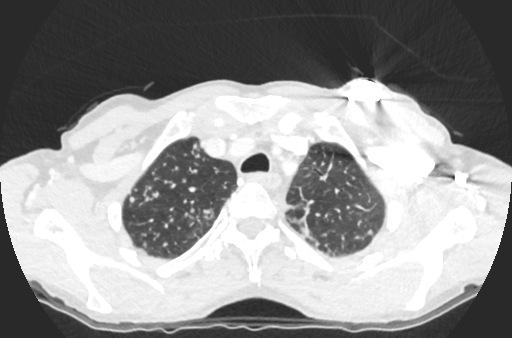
CT of the chest with intravenous contrast, six axial slices from top to bottom, lung window settings.
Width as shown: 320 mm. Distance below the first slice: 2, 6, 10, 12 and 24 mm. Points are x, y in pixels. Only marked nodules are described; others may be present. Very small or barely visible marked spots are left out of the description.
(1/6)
This slice shows two pulmonary nodules. (1) Lung nodule, 0.4 x 0.4 cm, in the right apical zone, close to the pleura, at (132, 199). (2) 0.4 x 0.4 cm lung nodule in the left upper zone, posteriorly, at (371, 233).
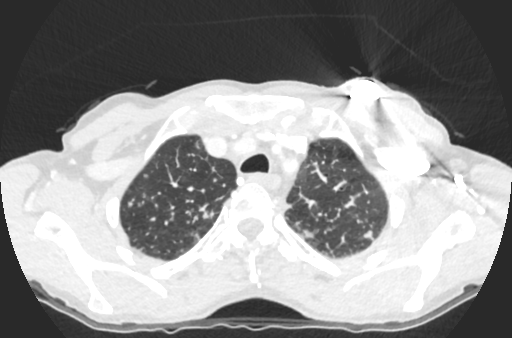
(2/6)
Five nodules are seen on this slice. (1) 0.4 x 0.3 cm lung nodule in the right apical lung, close to the pleura, at (130, 204). (2) 0.3 x 0.2 cm lung nodule in the right upper zone, close to the pleura, at (147, 176). (3) 0.4 x 0.3 cm lung nodule in the right upper zone, at (206, 217). (4) Lung nodule, 0.4 x 0.2 cm, in the upper zone of the right lung, at (212, 214). (5) Lung nodule, 0.7 x 0.5 cm, in the left upper lung, posteriorly, at (369, 235).
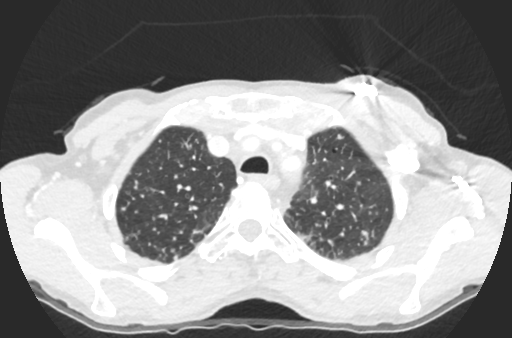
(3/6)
This slice shows at least two nodules. (1) 0.3 x 0.3 cm lung nodule in the upper zone of the left lung, at (358, 182). (2) 0.4 x 0.3 cm lung nodule in the upper zone of the left lung, posteriorly, at (364, 233).
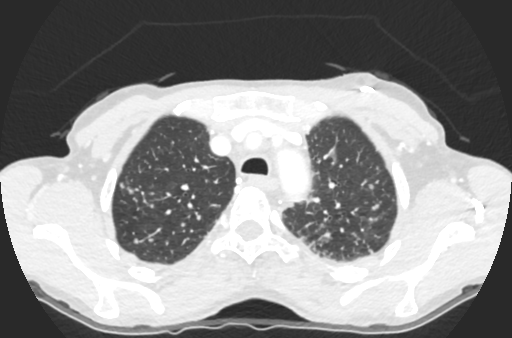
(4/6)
There are two pulmonary nodules on this slice. (1) Lung nodule, 0.4 x 0.3 cm, in the upper zone of the right lung, posteriorly, subpleural, at (136, 241). (2) Lung nodule, 0.4 x 0.3 cm, in the left upper zone, at (371, 187).
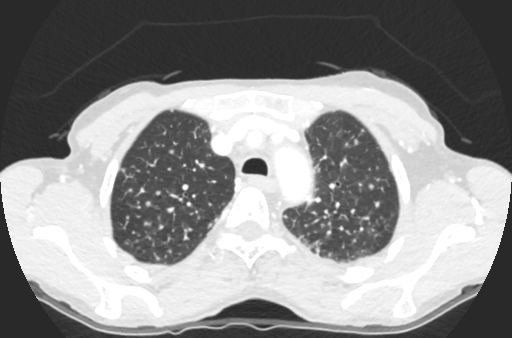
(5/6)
At least two nodules are seen on this slice. (1) Lung nodule, 0.4 x 0.4 cm, in the upper zone of the right lung, away from the chest wall, at (148, 204). (2) Lung nodule, 0.4 x 0.4 cm, in the left upper lung, at (371, 186).
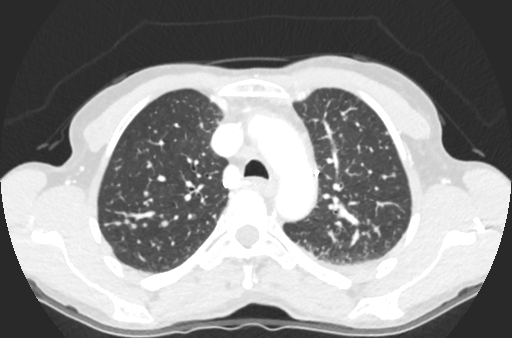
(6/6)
There are two pulmonary nodules on this slice. (1) Lung nodule, 0.4 x 0.3 cm, in the upper zone of the right lung, posteriorly, surrounded by aerated lung, at (126, 222). (2) 0.5 x 0.4 cm lung nodule in the upper zone of the right lung, posteriorly, surrounded by aerated lung, at (165, 224).
IMPRESSION: Multiple pulmonary nodules in both lungs.